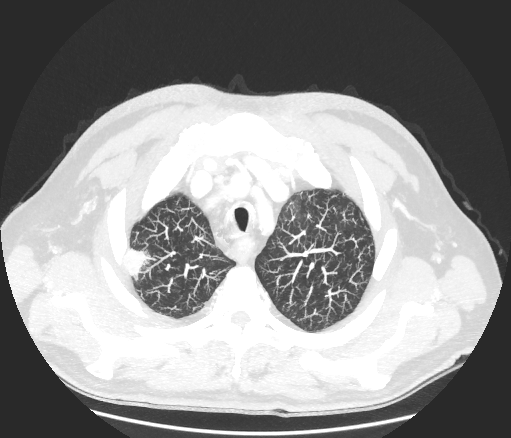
Thoracic CT, contrast-enhanced, axial MIP over 11 mm, lung window.
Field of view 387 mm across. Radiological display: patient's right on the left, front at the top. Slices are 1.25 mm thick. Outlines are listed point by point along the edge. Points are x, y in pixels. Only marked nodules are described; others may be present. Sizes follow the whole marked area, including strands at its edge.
FINDINGS: There is an irregularly shaped solid lung nodule in the right upper lobe, measuring about 28 by 27 mm. Outline: (128, 247) (120, 263) (124, 268) (126, 278) (133, 276) (136, 281) (139, 273) (147, 272) (141, 270) (144, 261) (151, 259) (154, 261) (156, 258) (146, 255) (144, 248) (140, 251).
Conclusion: Right upper lobe: solid lung nodule, 28 mm.